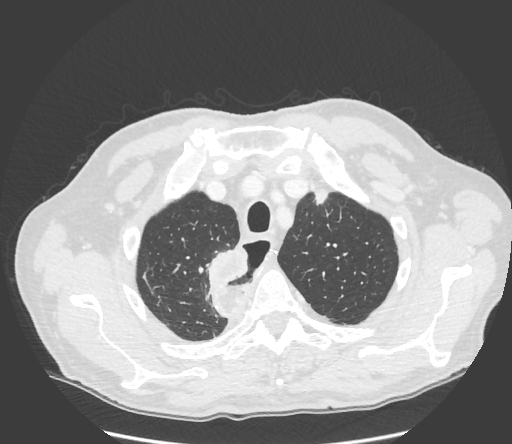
Thoracic CT with intravenous contrast, axial slice, lung window (level -600, width 1600 HU).
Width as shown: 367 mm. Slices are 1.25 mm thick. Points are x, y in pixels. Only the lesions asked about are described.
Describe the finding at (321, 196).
Solid nodule in the left upper lobe, anterior, in contact with the chest wall pleura, about 13 by 10 mm. It is dense throughout, with no ground-glass part.